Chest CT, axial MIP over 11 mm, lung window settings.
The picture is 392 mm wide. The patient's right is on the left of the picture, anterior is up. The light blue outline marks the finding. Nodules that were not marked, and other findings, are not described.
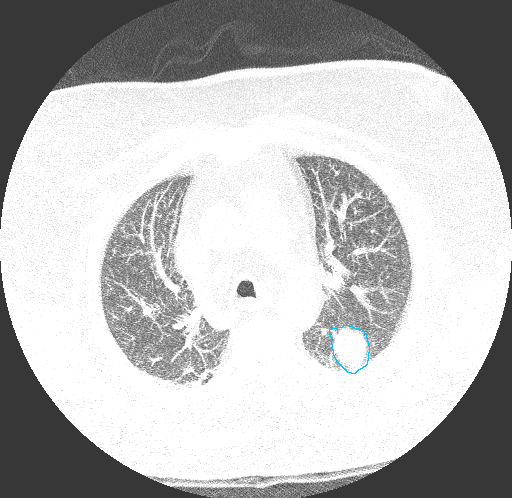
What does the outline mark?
Solid mass in the left upper zone, posteriorly, about 3.8 x 3.0 cm.